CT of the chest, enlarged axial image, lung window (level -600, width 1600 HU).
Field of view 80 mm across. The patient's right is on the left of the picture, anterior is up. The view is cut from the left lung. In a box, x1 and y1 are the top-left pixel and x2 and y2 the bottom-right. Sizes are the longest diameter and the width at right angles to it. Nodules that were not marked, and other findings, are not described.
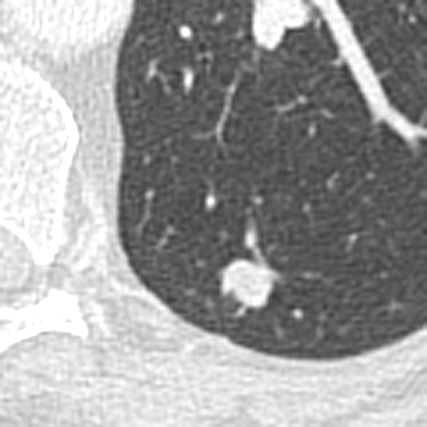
Solid pulmonary nodule in the left lung, about 11 by 10 mm. Location on the image: x1=221 y1=260 x2=273 y2=312.